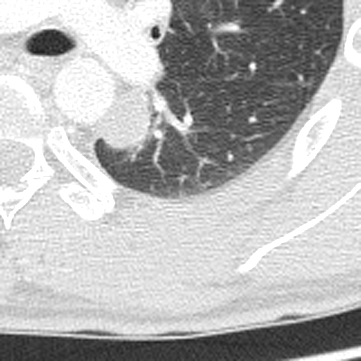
CT of the chest, magnified transverse slice, lung window (level -500, width 1500 HU).
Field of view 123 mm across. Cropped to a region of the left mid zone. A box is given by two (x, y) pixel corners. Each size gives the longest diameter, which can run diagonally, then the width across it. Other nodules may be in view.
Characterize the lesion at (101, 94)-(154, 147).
Oval solid nodule in the mid zone of the left lung, abutting the mediastinal or hilar structures, about 2.2 x 1.4 cm. It is dense throughout, with no ground-glass part.